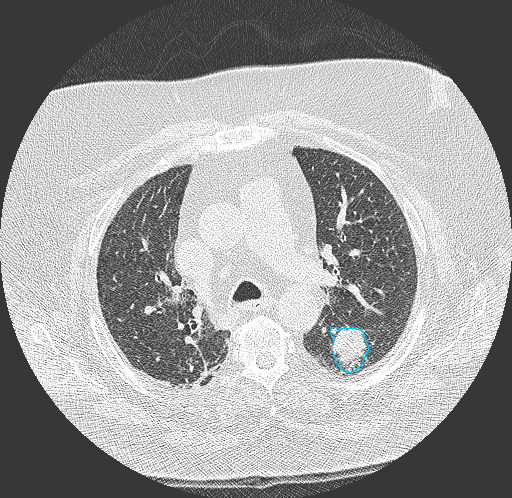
CT of the chest, axial image, lung window (level -600, width 1500 HU).
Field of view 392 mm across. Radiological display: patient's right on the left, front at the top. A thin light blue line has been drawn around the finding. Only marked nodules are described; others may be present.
- Findings: There is a solid mass in the left upper zone, posteriorly, measuring about 36 x 27 mm.
- Impression: 36 mm solid mass in the upper zone of the left lung.